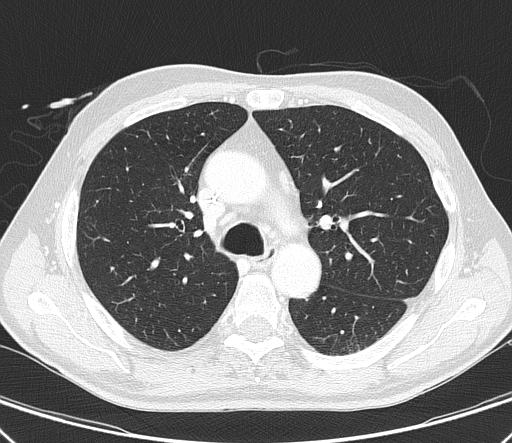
Thoracic CT, series of four axial images, cranial to caudal, lung window.
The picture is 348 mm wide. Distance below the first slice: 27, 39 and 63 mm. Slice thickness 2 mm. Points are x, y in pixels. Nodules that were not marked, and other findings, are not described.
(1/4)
No marked nodule on this slice.
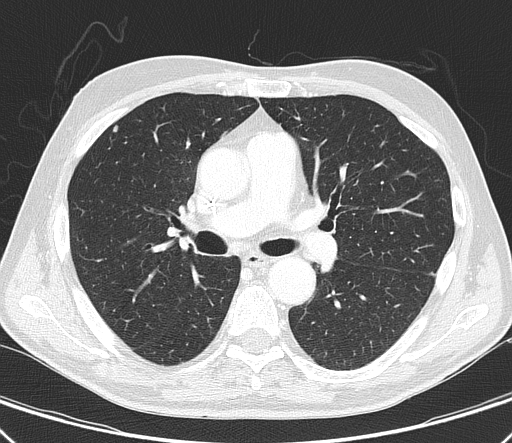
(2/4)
This slice shows a nodule of about 5 by 3 mm in the mid zone of the right lung, anterior, peripheral. It lies at (116, 128).
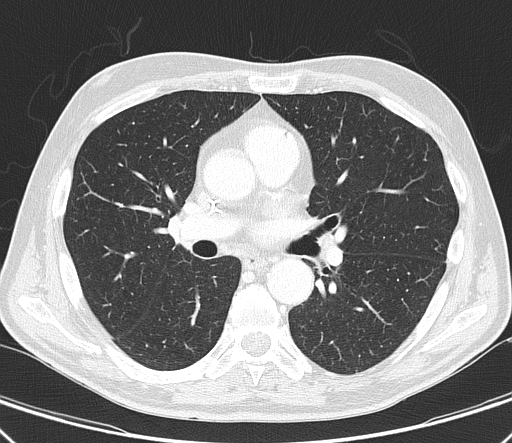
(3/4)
No marked nodule on this slice.
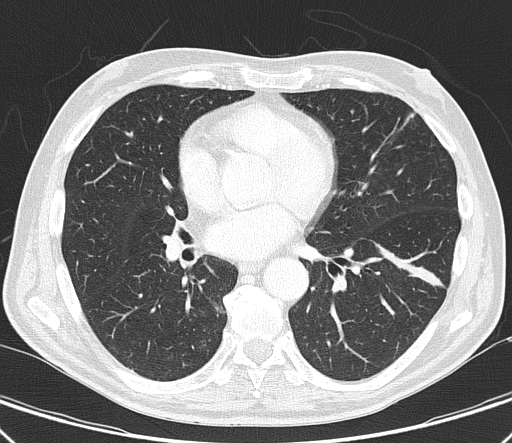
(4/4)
A solid nodule is seen in the left lung, anteriorly; it measures about 3 mm on this slice. It is larger on the slices below. Position: (411, 116).
Conclusion: Two nodules are seen on these slices, one in each lung.